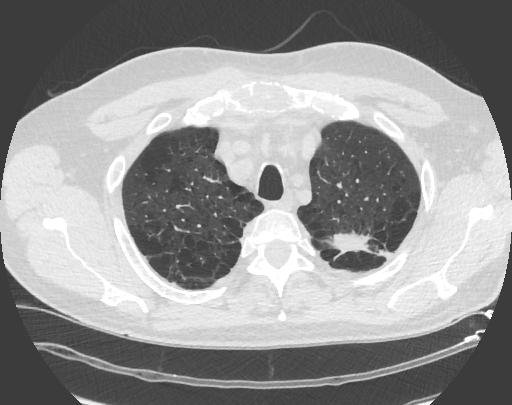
Chest CT, axial image, lung window (level -600, width 1600 HU).
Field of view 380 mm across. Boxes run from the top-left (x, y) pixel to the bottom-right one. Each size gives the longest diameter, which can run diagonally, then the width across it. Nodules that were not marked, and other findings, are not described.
This slice shows an irregular solid mass of about 31 by 17 mm in the left lung, posterior, close to the pleura. It is dense throughout, with no ground-glass part. Position: (331, 233) to (371, 253).